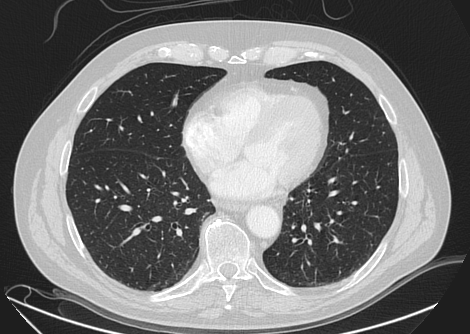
Chest CT, series of five axial images, cranial to caudal, lung window (level -450, width 1500 HU).
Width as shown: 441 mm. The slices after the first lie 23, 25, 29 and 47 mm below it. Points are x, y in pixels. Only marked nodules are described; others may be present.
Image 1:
No nodule is recorded at this level.
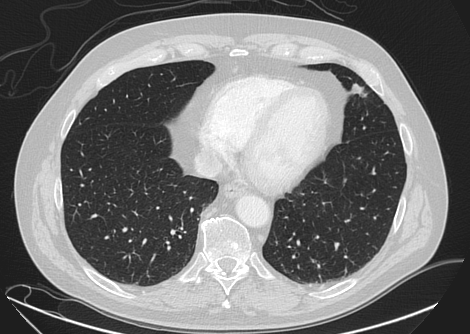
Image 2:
A solid nodule is seen in the left lower lobe, posteriorly; it measures about 0.5 x 0.4 cm on this slice. This slice passes near its upper edge. Location on the image: (316, 261).
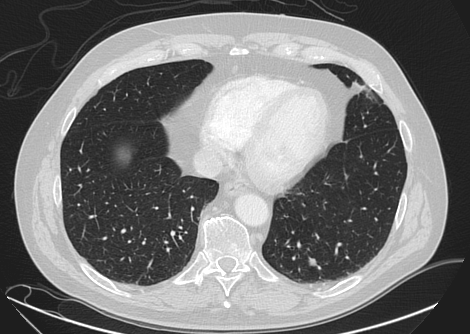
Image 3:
This slice shows a solid nodule of about 0.9 x 0.7 cm in the left lower lobe, posterior. Position: (312, 261).
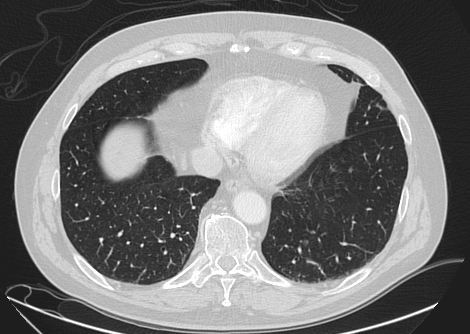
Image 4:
A solid nodule is seen in the left lower lobe, posteriorly; it measures about 1.1 x 0.3 cm on this slice. This slice passes near its lower edge. It lies at (310, 262).
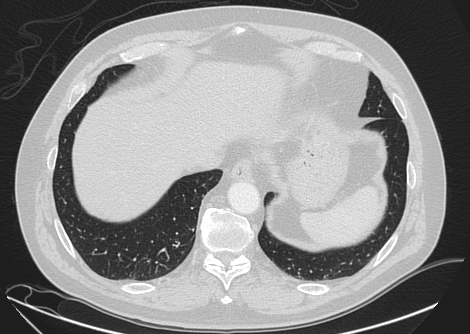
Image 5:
No nodule is recorded at this level.
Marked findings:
Solid nodule in the left lower lobe, up to 1.1 cm on these images.